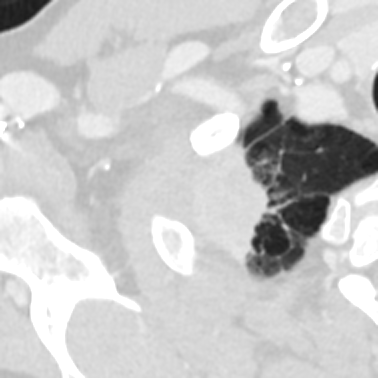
Chest CT, eight enlarged axial slices from top to bottom, lung window (level -450, width 1500 HU).
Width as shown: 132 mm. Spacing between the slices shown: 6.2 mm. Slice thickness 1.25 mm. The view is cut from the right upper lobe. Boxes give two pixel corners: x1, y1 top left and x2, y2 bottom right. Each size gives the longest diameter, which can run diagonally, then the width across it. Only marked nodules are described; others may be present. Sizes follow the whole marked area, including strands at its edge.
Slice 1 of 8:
There is a mass in the right upper lobe, measuring about 40 x 27 mm. Position: x1=194 y1=150 x2=267 y2=263.
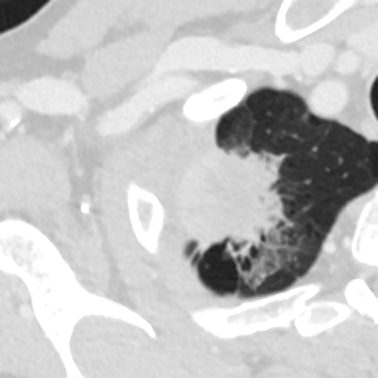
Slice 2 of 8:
This slice shows a mass of about 38 x 36 mm in the right upper lobe, in contact with the chest wall pleura. Position: x1=178 y1=148 x2=279 y2=245.
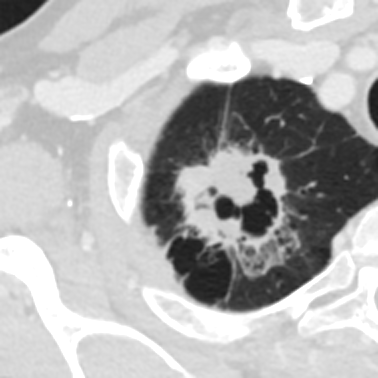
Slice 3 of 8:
This slice shows a mass of about 38 x 34 mm in the right upper lobe. It lies within x1=178 y1=150 x2=284 y2=248.
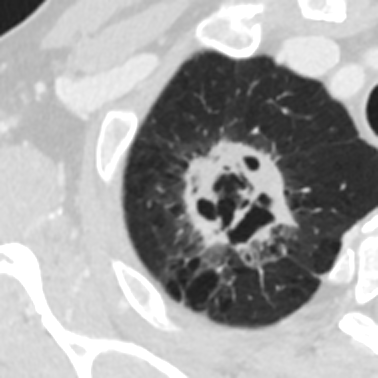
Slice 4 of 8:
There is a mass in the right upper lobe, measuring about 41 x 38 mm. It is larger on the slices above. Position: x1=186 y1=142 x2=292 y2=245.
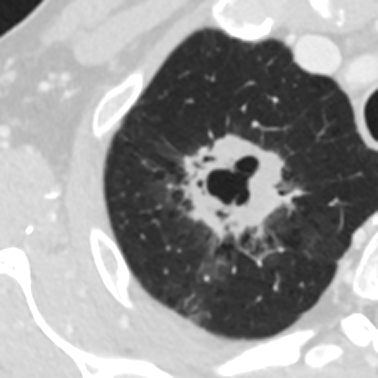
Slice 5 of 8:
There is a mass in the right upper lobe, measuring about 41 x 34 mm. It is larger on the slices above. Location on the image: x1=186 y1=136 x2=299 y2=234.
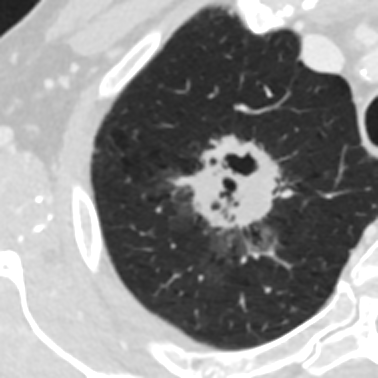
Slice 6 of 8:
Mass in the right upper lobe, about 36 x 32 mm. It is larger on the slices above. Its bounding box is x1=176 y1=136 x2=279 y2=227.
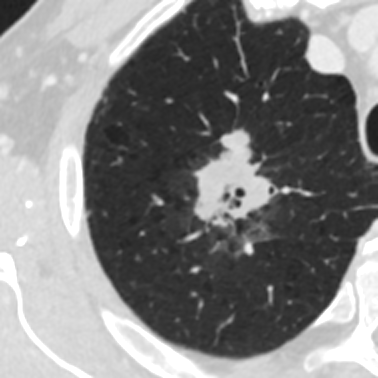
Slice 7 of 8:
This slice shows a mass of about 32 x 26 mm in the right upper lobe. It is larger on the slices above. Position: x1=196 y1=132 x2=268 y2=217.
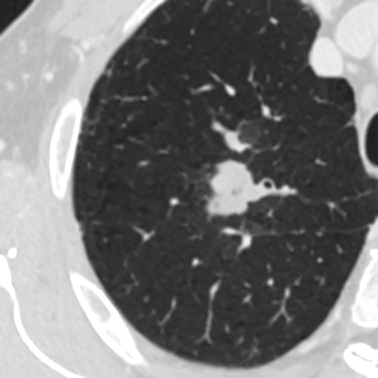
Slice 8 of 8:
Mass in the right upper lobe, about 23 x 18 mm. This slice passes near its lower edge. Position: x1=210 y1=162 x2=274 y2=212.
Conclusion: Cavitating mass in the right upper lobe, up to 41 mm on these images.